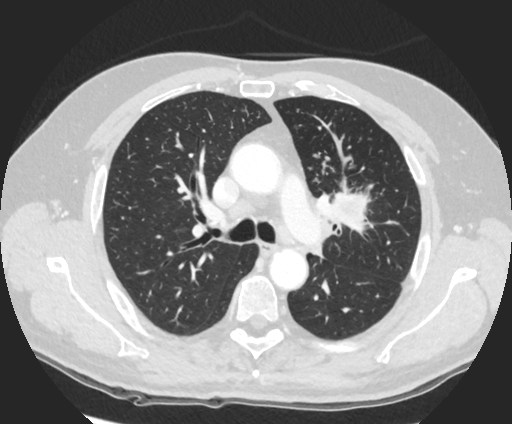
CT of the chest, contrast-enhanced, series of four axial images, cranial to caudal, lung window.
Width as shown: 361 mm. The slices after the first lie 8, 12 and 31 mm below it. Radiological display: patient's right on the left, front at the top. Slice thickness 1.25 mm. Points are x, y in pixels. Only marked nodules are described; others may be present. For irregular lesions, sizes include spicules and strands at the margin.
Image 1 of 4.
This slice shows a solid mass of about 34 x 26 mm in the left lung. Location on the image: (353, 207).
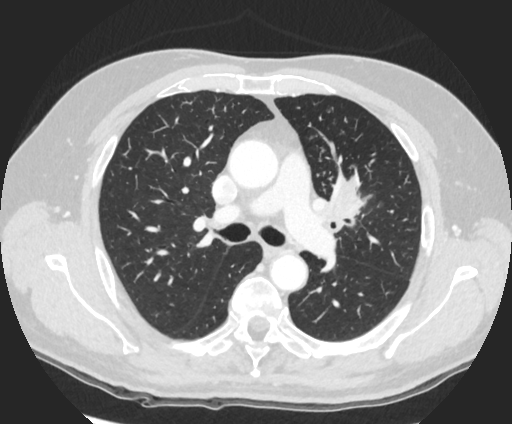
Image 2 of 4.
There is a solid mass in the left lung, measuring about 39 x 22 mm. It lies at (346, 204).
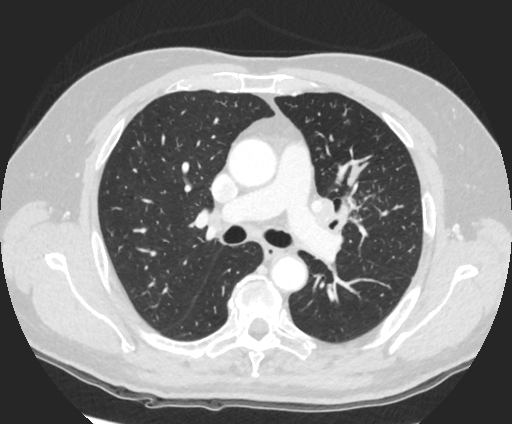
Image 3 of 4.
Solid pulmonary nodule in the left lung, about 14 x 7 mm. Position: (344, 210).
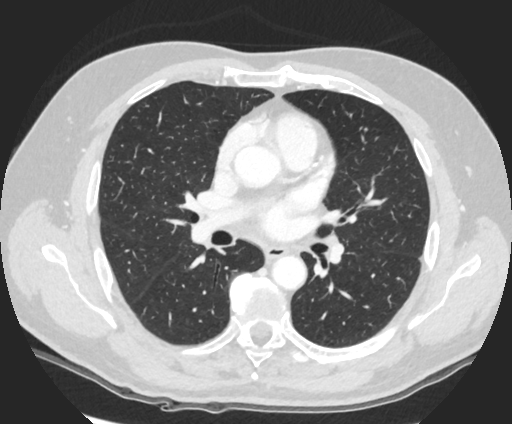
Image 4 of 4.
No marked nodule on this slice.
Conclusion: Solid mass in the left lung, up to 39 mm on these images.